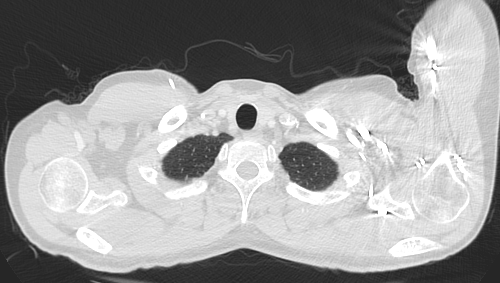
Chest CT, contrast-enhanced, five axial slices from top to bottom, lung window.
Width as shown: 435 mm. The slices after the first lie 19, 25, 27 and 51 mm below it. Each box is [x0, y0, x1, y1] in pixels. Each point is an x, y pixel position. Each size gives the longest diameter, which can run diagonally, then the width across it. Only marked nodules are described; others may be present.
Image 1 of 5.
No marked nodule on this slice.
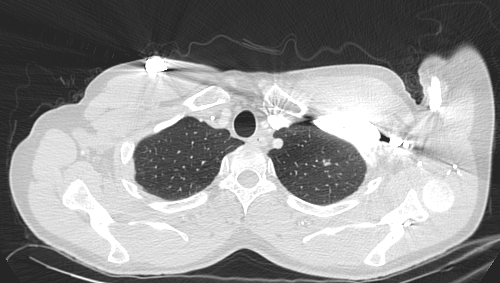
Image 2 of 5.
This slice shows a solid nodule of about 0.6 x 0.4 cm in the left upper lobe. It is larger on the slices below. Position: (328, 163).
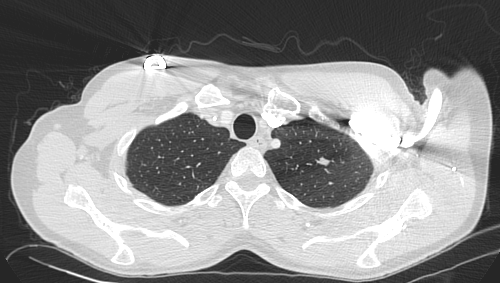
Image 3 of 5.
At this level it is about 1.0 x 0.9 cm. It lies within [318, 157, 329, 166].
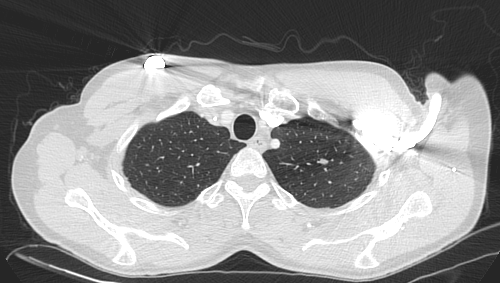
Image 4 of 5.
At this level it is about 0.8 x 0.5 cm. Location on the image: [320, 158, 328, 164].
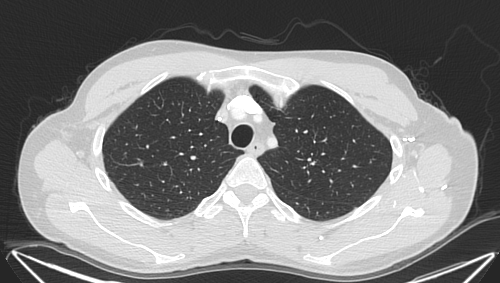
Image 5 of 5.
No marked nodule on this slice.
Conclusion: Solid nodule in the left upper lobe. It has a volume of about 470 mm³ and a craniocaudal extent of 12 mm.